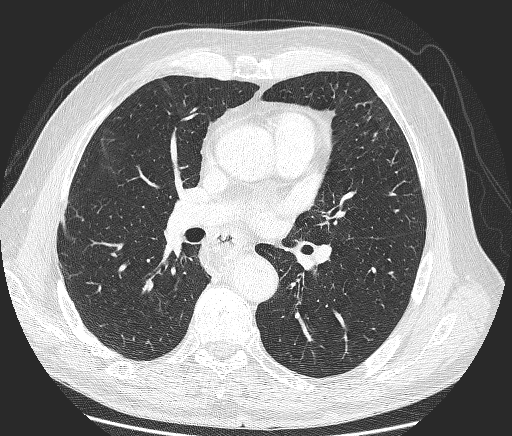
Chest CT, contrast-enhanced, three axial slices from top to bottom, lung window.
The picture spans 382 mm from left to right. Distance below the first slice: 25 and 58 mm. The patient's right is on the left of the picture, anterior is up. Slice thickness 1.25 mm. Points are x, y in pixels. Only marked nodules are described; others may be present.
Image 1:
No nodule is recorded at this level.
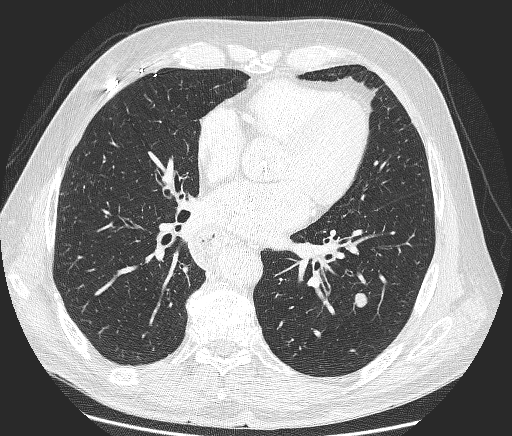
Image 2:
A solid nodule is seen in the left lung, posteriorly, away from the chest wall; it measures about 12 by 10 mm on this slice. It is of uniform soft-tissue density and hides the vessels within it. Position: (361, 300).
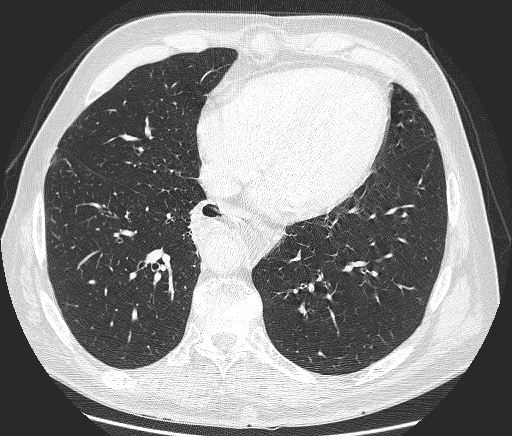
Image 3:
No nodule is recorded at this level.
Impression: Solid nodule in the left lung, up to 12 mm on these images.